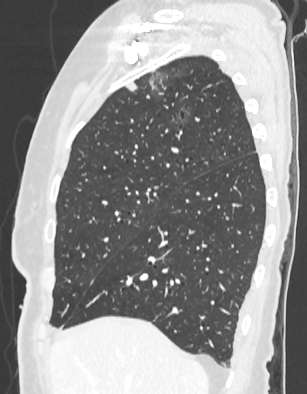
CT of the chest, sagittal reformatted image, lung window.
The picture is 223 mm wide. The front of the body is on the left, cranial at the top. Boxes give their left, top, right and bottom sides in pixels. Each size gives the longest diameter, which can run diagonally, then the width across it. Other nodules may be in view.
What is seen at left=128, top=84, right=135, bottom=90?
Solid lesion in the upper zone, about 6 mm. It is of uniform soft-tissue density and hides the vessels within it.